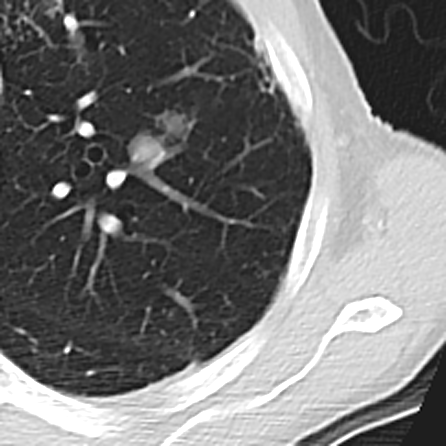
Thoracic CT, magnified axial slice, lung window settings.
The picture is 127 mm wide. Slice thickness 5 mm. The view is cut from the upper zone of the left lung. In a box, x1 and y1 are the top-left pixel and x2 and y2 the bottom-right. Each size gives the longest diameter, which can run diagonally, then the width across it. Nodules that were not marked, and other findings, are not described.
- Findings: This slice shows two pulmonary nodules. (1) Pulmonary nodule, 12 x 10 mm, in the upper zone of the left lung, within x1=127 y1=134 x2=164 y2=168. (2) Pulmonary nodule, 9 x 7 mm, in the left upper zone, within x1=160 y1=112 x2=186 y2=140.